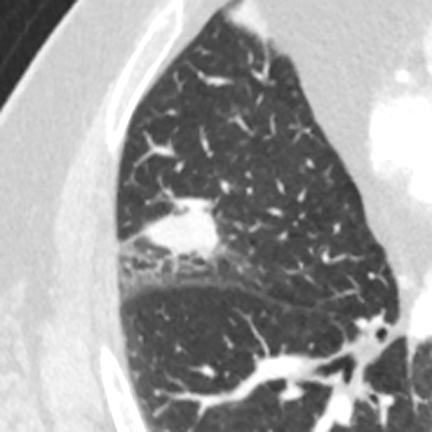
CT of the lungs, magnified transverse slice, lung window settings.
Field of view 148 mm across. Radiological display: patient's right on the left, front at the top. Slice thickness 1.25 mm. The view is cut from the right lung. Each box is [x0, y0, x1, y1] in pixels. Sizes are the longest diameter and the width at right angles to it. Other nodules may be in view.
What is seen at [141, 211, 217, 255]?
Solid mass in the right lung, about 2.7 x 1.6 cm.